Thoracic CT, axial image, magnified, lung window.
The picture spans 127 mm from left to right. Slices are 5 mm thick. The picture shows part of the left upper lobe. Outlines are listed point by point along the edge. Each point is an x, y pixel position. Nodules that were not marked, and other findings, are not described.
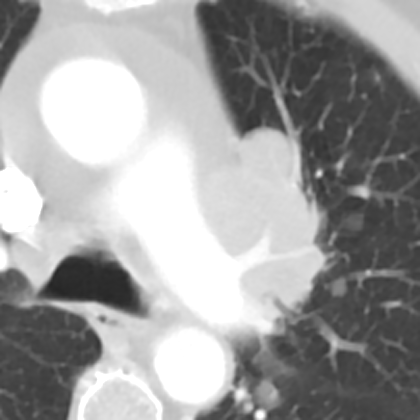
There are four pulmonary lesions on this slice. (1) 65 by 38 mm solid lung mass in the left upper lobe, against the mediastinum or hilum, outline 258,125 241,140 239,161 206,181 200,211 239,271 239,333 277,338 316,288 327,257 320,237 328,221 305,186 298,139. (2) Solid nodule, 10 by 7 mm, in the left lung, outline 264,379 256,385 254,396 262,408 274,409 280,399 273,385. (3) Nodule, 6 by 4 mm, in the left lung, outline 346,283 337,281 329,287 329,292 333,296 340,296 346,292. (4) Nodule, 8 by 5 mm, in the left lung, away from the chest wall, outline 365,217 352,214 340,229 358,230 365,223.